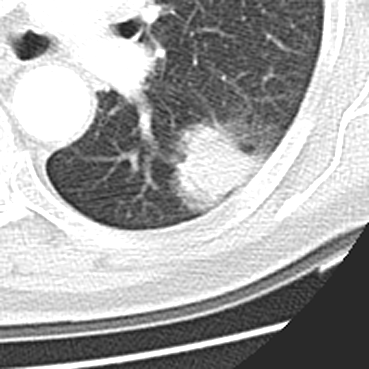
Chest CT, axial image, magnified, lung window settings.
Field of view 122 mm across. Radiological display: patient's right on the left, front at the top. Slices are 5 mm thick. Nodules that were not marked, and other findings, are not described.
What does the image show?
There is a solid mass in the lung, measuring about 30 by 27 mm.